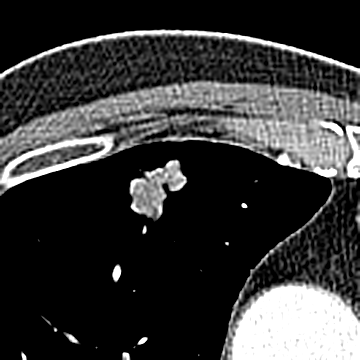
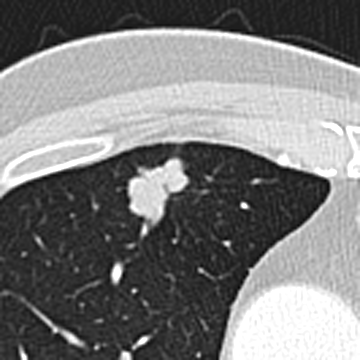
CT of the lungs, enlarged axial slice, mediastinal window, then lung window.
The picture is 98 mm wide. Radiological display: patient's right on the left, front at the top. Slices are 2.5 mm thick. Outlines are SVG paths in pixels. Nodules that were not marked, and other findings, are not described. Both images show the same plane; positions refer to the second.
- Findings: Solid nodule in the lung, peripheral, about 21 x 16 mm.
- Appearance: It is dense throughout, with no ground-glass part. On the soft-tissue window it remains visible, about 50 HU. It lies about 4 mm from the chest wall pleura.
- Position: Its outline runs through M180 158H173L150 171L139 168L140 175L131 179L127 186L130 209L152 228L158 226L164 217L168 197L182 194L191 185V177Z.
- Impression: 21 mm solid nodule in the lung.